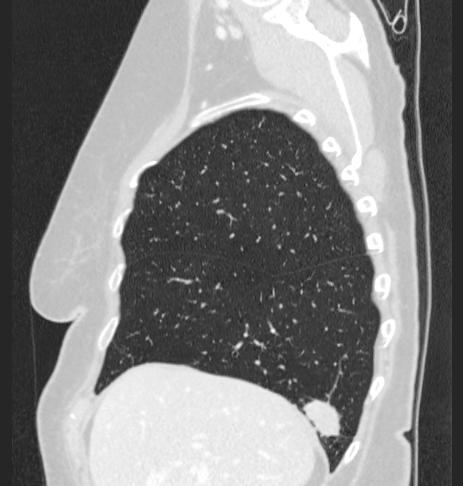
CT of the lungs, contrast-enhanced, sagittal reconstruction, lung window.
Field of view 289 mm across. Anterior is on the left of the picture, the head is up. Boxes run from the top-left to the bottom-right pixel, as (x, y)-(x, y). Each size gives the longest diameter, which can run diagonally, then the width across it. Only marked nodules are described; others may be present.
Description: There is a solid nodule in the lower lobe, measuring about 30 x 20 mm. It is dense throughout, with no ground-glass part. It lies within (302, 400)-(341, 435).
Conclusion: Solid nodule in the lower lobe, 30 mm.